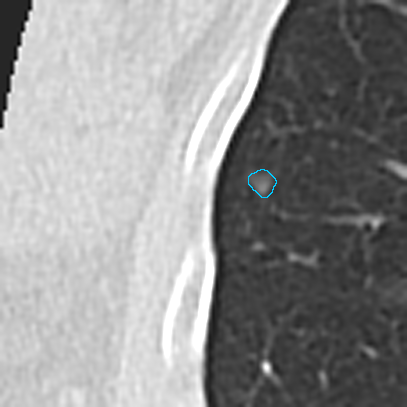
CT of the lungs, enlarged axial slice, lung window settings.
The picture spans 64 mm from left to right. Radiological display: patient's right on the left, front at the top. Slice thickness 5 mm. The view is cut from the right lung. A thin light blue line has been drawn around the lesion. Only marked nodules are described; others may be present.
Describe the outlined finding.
Nodule in the right lung, about 0.4 x 0.4 cm.